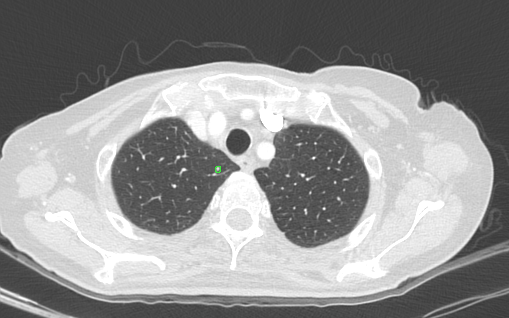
Chest CT, contrast-enhanced, transverse slice, lung window.
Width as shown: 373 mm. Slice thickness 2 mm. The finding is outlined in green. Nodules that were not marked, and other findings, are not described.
FINDINGS: Nodule in the right upper lobe, about 0.4 x 0.3 cm.
Summary: Right upper lobe: nodule, 0.4 cm.